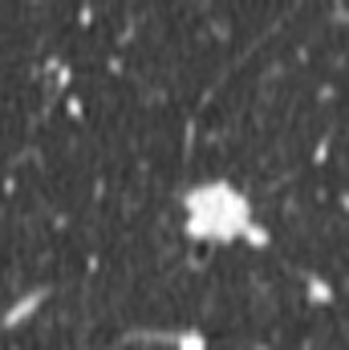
CT of the chest, sagittal reconstruction, magnified, lung window (level -550, width 1400 HU).
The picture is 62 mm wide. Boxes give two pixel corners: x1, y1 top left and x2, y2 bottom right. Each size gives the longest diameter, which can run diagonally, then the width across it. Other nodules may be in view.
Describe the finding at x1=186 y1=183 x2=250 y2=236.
Solid nodule, about 1.3 x 0.9 cm. It is dense throughout, with no ground-glass part.